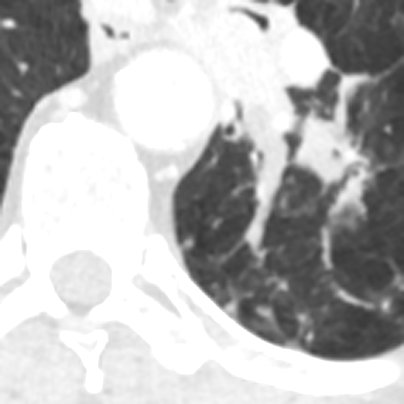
CT of the lungs, enlarged axial image, lung window settings.
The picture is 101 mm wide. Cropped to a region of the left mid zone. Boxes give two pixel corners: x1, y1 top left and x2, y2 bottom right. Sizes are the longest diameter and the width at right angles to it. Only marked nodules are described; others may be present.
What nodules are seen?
Two nodules are seen on this slice. (1) 2.0 x 0.7 cm solid lesion in the left mid lung, abutting the mediastinal or hilar structures, within x1=251 y1=111 x2=284 y2=188. (2) 1.5 x 1.0 cm solid lesion in the left lung, within x1=300 y1=122 x2=338 y2=179.